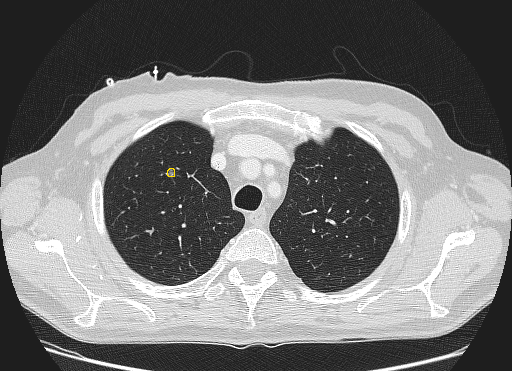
CT of the chest, transverse slice, lung window settings.
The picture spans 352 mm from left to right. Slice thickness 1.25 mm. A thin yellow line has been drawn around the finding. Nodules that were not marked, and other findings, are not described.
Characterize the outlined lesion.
A solid nodule is seen in the right upper lung, anteriorly; it measures about 5 mm on this slice.